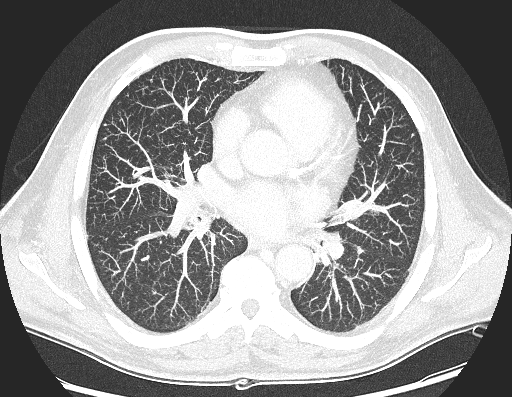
CT of the lungs with intravenous contrast, axial maximum intensity projection, 10 mm slab, lung window settings.
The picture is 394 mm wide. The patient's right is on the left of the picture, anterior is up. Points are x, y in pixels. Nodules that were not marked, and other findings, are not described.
This projection shows a solid lung nodule of about 7 x 5 mm in the left mid lung. It lies at (359, 251).